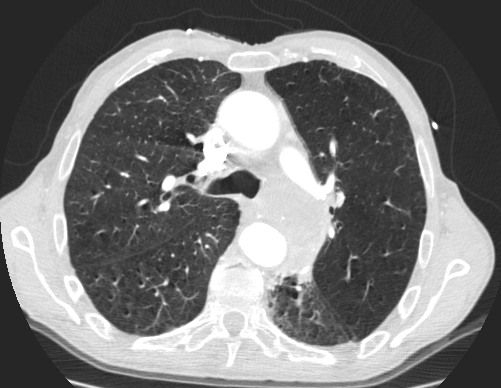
CT of the lungs, contrast-enhanced, axial slice, lung window.
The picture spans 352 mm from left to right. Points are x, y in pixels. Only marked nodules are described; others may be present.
Findings: A solid mass is seen in the left lung, abutting the mediastinal or hilar structures; it measures about 66 by 42 mm on this slice. Location on the image: (306, 219).
IMPRESSION: Left lung: solid mass, 66 mm. A lung mass over 3 cm is treated as cancer until proven otherwise and usually needs PET/CT and tissue sampling.